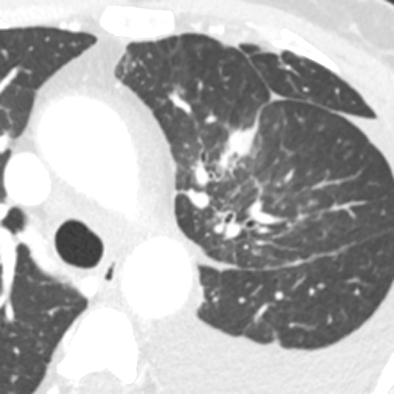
Chest CT, series of five magnified axial images, cranial to caudal, lung window.
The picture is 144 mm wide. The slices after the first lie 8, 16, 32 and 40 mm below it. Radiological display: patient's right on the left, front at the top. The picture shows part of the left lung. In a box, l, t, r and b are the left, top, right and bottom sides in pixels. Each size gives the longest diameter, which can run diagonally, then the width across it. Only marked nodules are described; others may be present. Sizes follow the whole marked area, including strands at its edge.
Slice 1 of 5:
A solid lung mass is seen in the left lung; it measures about 2.1 x 1.0 cm on this slice. Location on the image: l=219, t=123, r=259, b=169.
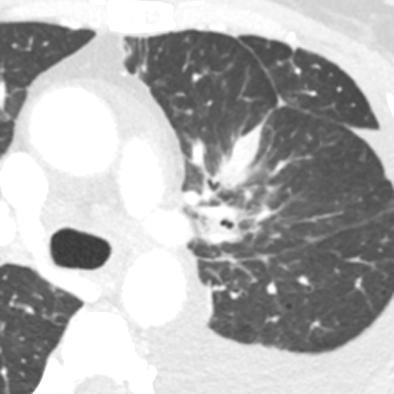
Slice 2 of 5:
About 2.6 x 1.1 cm here. Position: l=215, t=126, r=260, b=190.
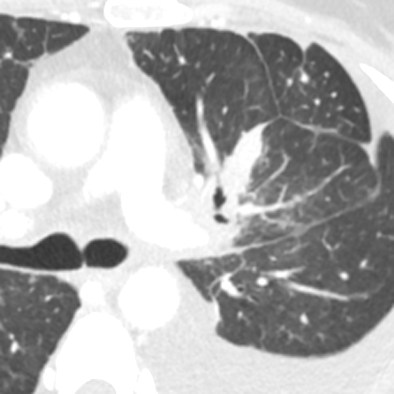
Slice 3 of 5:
About 3.1 x 1.3 cm here. It lies within l=219, t=125, r=264, b=202.
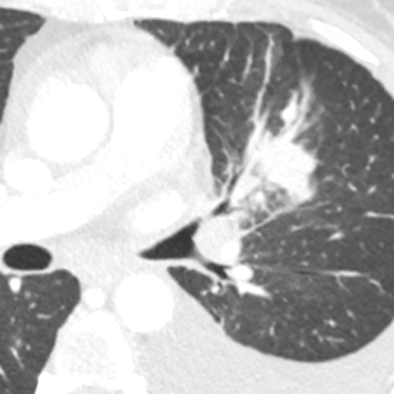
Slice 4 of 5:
About 4.2 x 3.5 cm here. It is dense throughout, with no ground-glass part. Its bounding box is l=237, t=96, r=315, b=202.
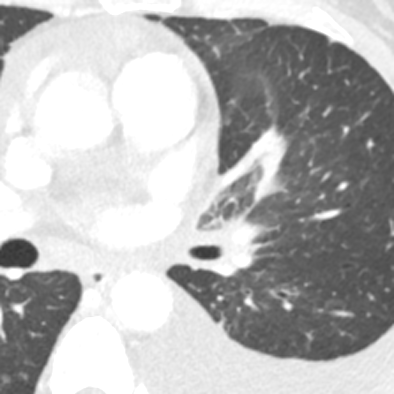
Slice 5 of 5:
The lung mass measures about 2.6 x 1.3 cm here. Position: l=247, t=132, r=285, b=200.
Impression: Solid lung mass in the left lung, up to 4.2 cm on these images.